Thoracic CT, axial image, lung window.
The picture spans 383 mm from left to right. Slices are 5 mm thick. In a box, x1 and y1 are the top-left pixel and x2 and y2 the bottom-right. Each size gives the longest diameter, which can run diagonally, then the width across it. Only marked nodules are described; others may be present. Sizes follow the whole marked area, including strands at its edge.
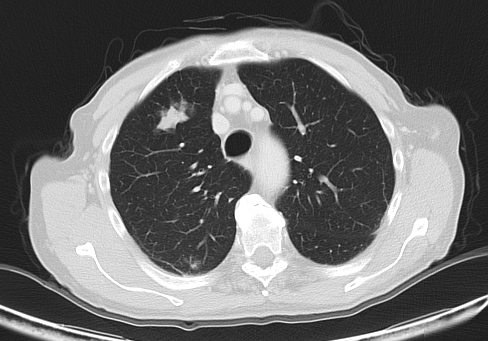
Findings: This slice shows at least two nodules. (1) 30 by 17 mm cluster of touching nodules or irregular nodule in the right upper lung, anteriorly, surrounded by aerated lung, within x1=157 y1=100 x2=189 y2=129. (2) 6 mm nodule in the right upper zone, posteriorly, within x1=191 y1=262 x2=197 y2=267.
Conclusion: Multiple pulmonary nodules in the right lung, up to 30 mm here.